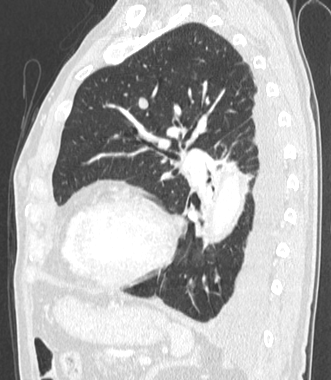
CT of the lungs, sagittal reformat, lung window.
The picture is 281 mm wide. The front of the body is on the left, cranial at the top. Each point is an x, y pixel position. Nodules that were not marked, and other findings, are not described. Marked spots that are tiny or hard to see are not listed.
On this image: There is a solid nodule in the upper lobe, measuring about 12 by 10 mm. It is dense throughout, with no ground-glass part. It lies at (143, 102).
Summary: 12 mm solid nodule in the upper lobe.